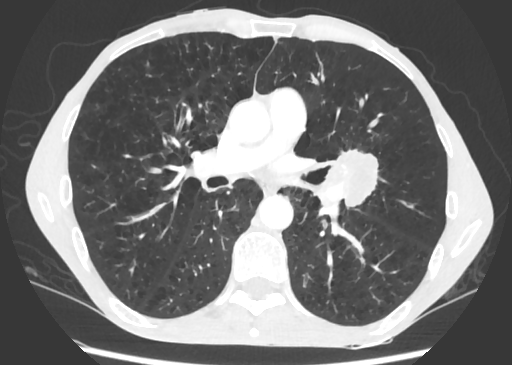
Chest CT with intravenous contrast, axial image, lung window.
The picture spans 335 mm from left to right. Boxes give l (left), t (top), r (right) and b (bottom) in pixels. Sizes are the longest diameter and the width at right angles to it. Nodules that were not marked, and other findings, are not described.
Findings: There is a solid mass in the left mid lung, measuring about 42 by 36 mm. It is of uniform soft-tissue density and hides the vessels within it. It lies within l=322, t=150, r=379, b=206.